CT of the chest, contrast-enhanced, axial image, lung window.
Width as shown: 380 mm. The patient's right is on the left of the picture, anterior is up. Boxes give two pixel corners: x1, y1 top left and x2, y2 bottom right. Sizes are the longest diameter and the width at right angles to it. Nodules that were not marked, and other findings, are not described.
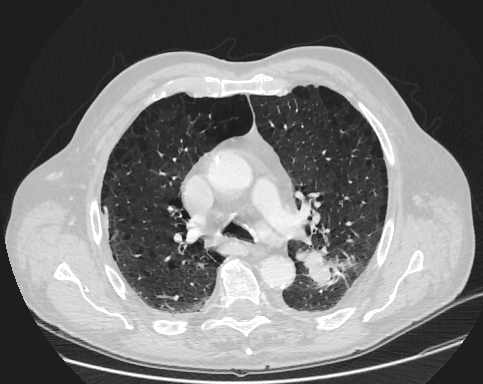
Solid mass in the left mid lung, posteriorly, abutting the mediastinal or hilar structures, about 3.6 x 2.4 cm. It is dense throughout, with no ground-glass part. It lies within x1=294 y1=250 x2=332 y2=287.